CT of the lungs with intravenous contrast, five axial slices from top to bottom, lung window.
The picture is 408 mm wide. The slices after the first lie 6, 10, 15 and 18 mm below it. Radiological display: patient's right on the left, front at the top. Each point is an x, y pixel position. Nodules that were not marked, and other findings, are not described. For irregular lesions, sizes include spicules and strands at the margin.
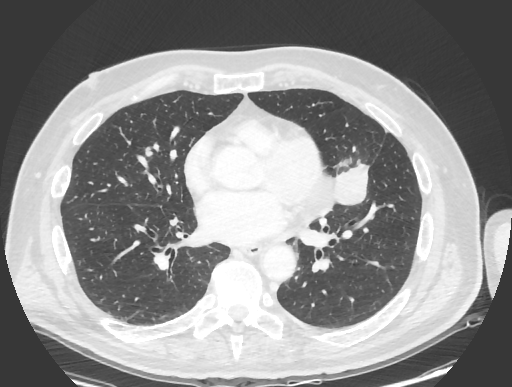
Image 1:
There is a solid mass in the left lung, measuring about 39 by 29 mm. Location on the image: (350, 188).
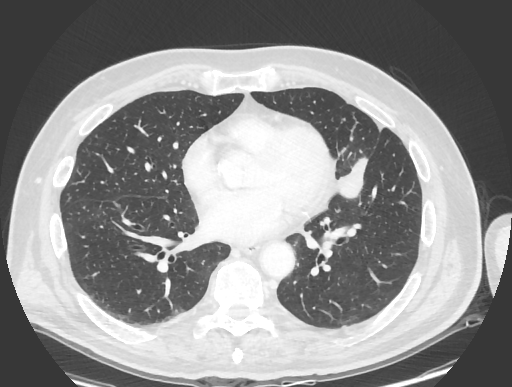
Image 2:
This slice shows a solid mass of about 37 by 20 mm in the left lung. It is larger on the slices above. Location on the image: (349, 186).
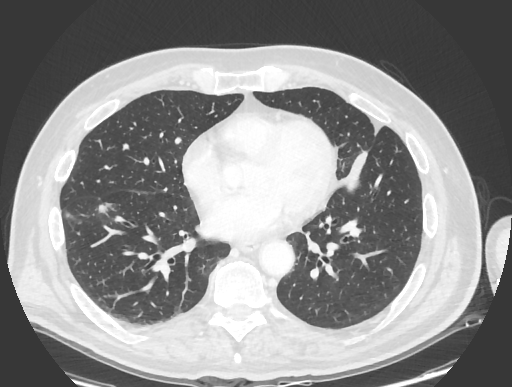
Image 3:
This slice shows two pulmonary lesions. (1) Nodule, 13 by 11 mm, in the right lung, at (104, 208). (2) Solid mass, 36 by 16 mm, in the left lung, at (352, 183).
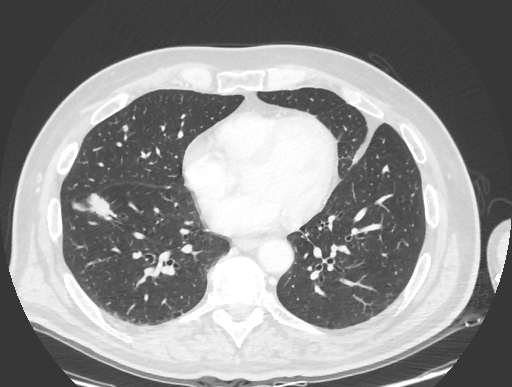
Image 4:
A group of merging nodules or irregular mass is seen in the right lung, peripheral; it measures about 37 by 18 mm on this slice. It lies at (96, 205).
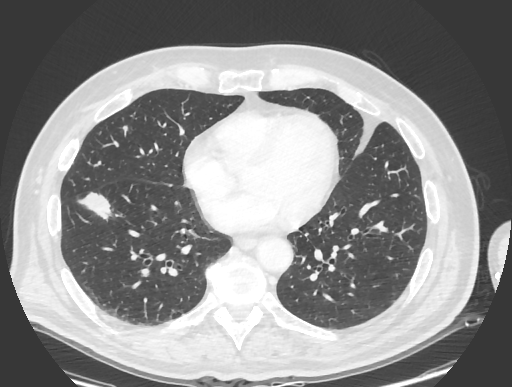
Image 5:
This slice shows a nodule of about 29 by 19 mm in the right lung, subpleural. It lies at (95, 201).
Summary: Multiple pulmonary lesions in both lungs.